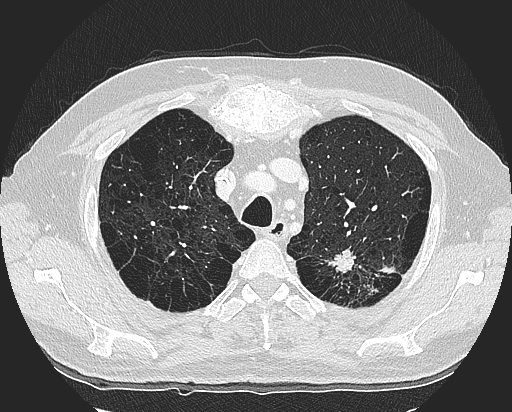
CT of the lungs with intravenous contrast, axial image, lung window (level -500, width 1500 HU).
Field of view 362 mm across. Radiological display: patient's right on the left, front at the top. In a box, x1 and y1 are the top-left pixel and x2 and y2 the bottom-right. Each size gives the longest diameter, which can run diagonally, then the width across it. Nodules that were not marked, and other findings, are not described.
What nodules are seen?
This slice shows two pulmonary nodules. (1) Solid lung nodule, 20 x 15 mm, in the left upper lung, posteriorly, within x1=330 y1=250 x2=356 y2=272. (2) Solid lung nodule, 12 x 5 mm, in the upper zone of the left lung, posterior, within x1=379 y1=267 x2=396 y2=274.